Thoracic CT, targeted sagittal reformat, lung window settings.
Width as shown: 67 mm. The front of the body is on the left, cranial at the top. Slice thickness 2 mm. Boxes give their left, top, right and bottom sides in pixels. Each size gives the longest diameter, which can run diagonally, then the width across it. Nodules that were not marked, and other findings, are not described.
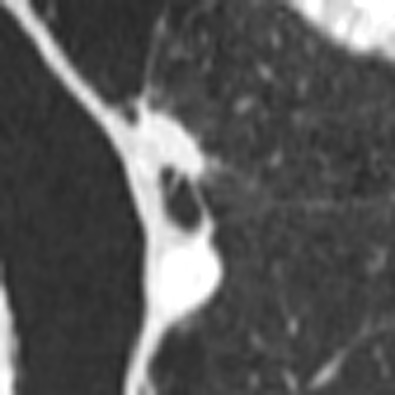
On this image: This plane shows an oval solid nodule of about 13 by 8 mm in the lung. It lies within left=141, top=118, right=205, bottom=170.
Conclusion: 13 mm solid nodule in the lung.